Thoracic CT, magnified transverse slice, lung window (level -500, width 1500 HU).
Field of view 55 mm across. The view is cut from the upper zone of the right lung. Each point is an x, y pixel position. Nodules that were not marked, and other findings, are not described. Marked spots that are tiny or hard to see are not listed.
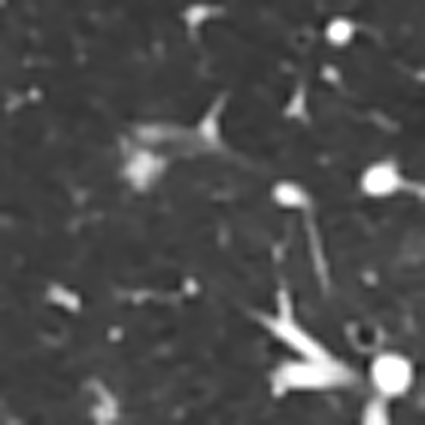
On this image: A solid pulmonary nodule is seen in the right upper lung; it measures about 4 mm on this slice. It is larger on the slices above. It lies at (144, 171).